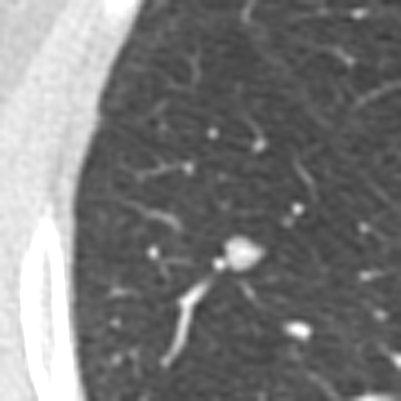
Chest CT, targeted axial slice, lung window.
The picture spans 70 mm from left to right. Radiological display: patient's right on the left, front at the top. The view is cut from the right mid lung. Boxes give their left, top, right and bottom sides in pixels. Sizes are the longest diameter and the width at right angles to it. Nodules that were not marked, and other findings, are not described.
This slice shows a pulmonary nodule of about 0.5 x 0.5 cm in the mid zone of the right lung, surrounded by aerated lung. Location on the image: left=227, top=242, right=251, bottom=269.